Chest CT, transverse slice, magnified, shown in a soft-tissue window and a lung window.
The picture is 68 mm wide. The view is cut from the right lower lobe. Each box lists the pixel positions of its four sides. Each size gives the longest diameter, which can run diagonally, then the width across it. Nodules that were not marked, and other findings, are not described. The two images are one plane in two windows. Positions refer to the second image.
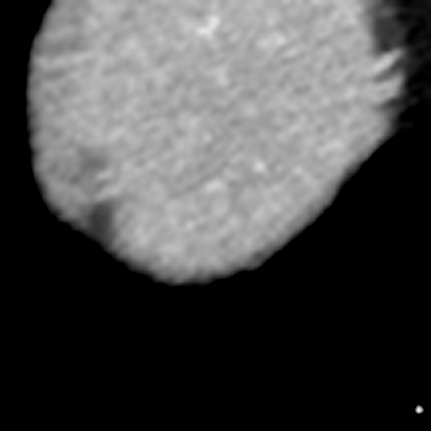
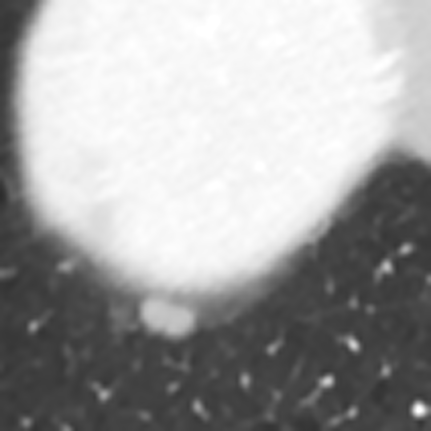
This slice shows a lung nodule of about 8 x 5 mm in the right lower lobe. It lies within left=143, top=301, right=194, bottom=336.